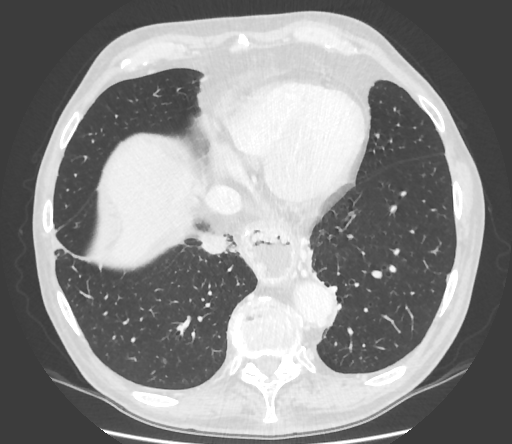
Thoracic CT, whole-chest slice followed by magnified views.
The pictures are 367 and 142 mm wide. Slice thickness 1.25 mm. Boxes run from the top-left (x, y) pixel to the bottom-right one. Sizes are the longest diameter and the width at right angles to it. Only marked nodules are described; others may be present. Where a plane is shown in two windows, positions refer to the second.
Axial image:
Solid lung mass in the right lower lung, about 30 x 16 mm. Position: (197, 231) to (235, 254).
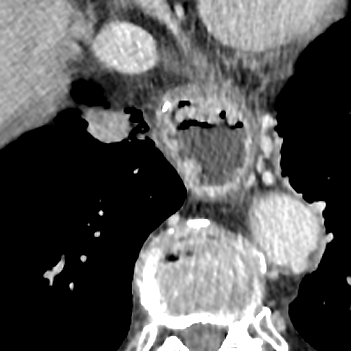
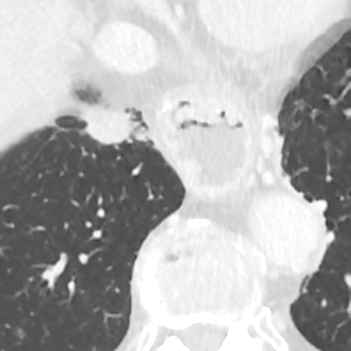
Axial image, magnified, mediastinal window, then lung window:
There is a solid lung mass in the right lower zone, measuring about 30 x 16 mm. It is of soft-tissue attenuation, about 80 HU. Its bounding box is (78, 103) to (146, 144).
IMPRESSION: Solid lung mass in the lower zone of the right lung, up to 30 mm on these images.